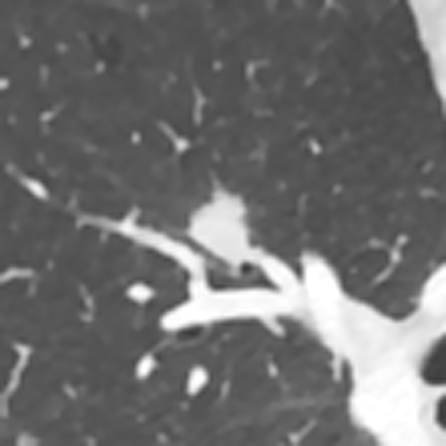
CT of the lungs, magnified transverse slice, lung window (level -600, width 1600 HU).
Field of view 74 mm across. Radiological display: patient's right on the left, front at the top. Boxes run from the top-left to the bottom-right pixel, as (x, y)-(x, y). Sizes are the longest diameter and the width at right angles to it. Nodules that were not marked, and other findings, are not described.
This slice shows a solid nodule of about 11 by 10 mm in the lung. Position: (193, 201)-(248, 264).